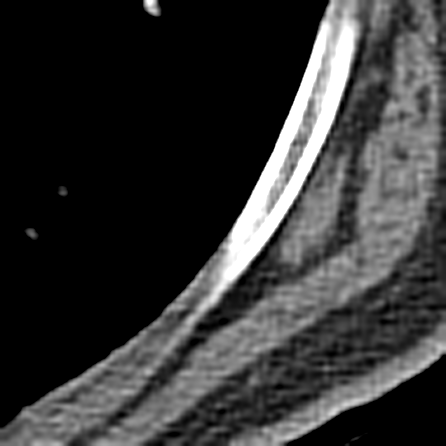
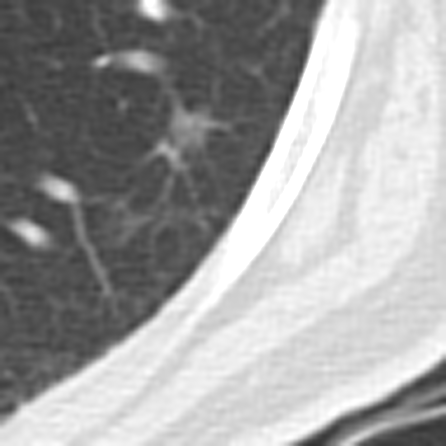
Chest CT, targeted transverse slice, mediastinal window, then lung window.
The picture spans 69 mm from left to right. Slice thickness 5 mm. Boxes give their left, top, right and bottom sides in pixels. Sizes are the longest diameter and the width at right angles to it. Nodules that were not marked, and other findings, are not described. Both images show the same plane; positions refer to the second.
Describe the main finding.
A nodule is seen in the lung, close to the pleura; it measures about 0.9 x 0.7 cm on this slice.
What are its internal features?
It lies about 7 mm from the chest wall pleura.
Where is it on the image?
It lies within left=174, top=108, right=220, bottom=154.